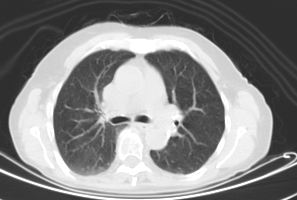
Chest CT without contrast, series of four axial images, cranial to caudal, lung window settings.
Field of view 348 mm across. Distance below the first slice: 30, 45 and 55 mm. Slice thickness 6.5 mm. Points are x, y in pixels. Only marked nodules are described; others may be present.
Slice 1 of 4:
No nodule is marked on this slice.
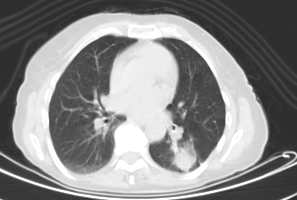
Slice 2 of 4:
Solid mass in the left lung, posterior, about 3.8 x 2.7 cm. It is dense throughout, with no ground-glass part. Position: (185, 158).
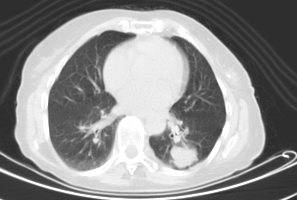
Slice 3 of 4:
Solid mass in the left lung, posteriorly, about 3.5 x 2.9 cm. Location on the image: (181, 157).
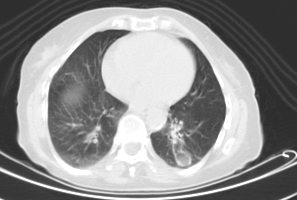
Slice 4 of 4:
This slice shows a solid nodule of about 2.1 x 1.7 cm in the left lung, posteriorly. It lies at (185, 160).
Summary: Solid mass in the left lung, up to 3.8 cm on these images.